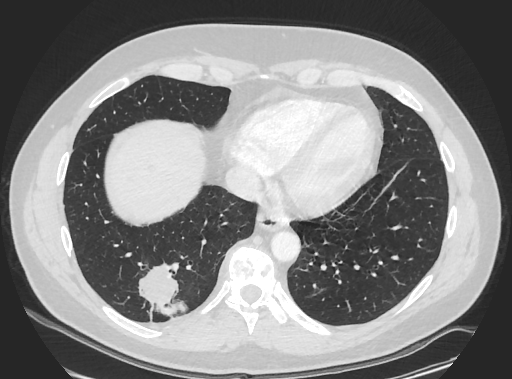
CT of the lungs, axial slice, lung window settings.
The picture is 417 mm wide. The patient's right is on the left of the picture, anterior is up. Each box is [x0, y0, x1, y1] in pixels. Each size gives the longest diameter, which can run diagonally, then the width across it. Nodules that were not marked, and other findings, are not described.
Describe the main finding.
A solid mass is seen in the right basal lung, posteriorly; it measures about 46 by 37 mm on this slice.
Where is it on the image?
Position: [139, 265, 186, 316].
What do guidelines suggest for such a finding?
A lung mass over 3 cm is treated as cancer until proven otherwise and usually needs PET/CT and tissue sampling.